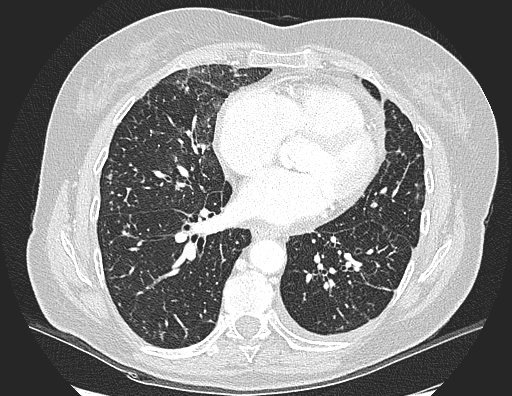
Chest CT, contrast-enhanced, axial image, lung window settings.
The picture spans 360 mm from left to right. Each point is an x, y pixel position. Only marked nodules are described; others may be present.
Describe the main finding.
Nodule in the right lung, subpleural, about 3 mm.
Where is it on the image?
Position: (110, 176).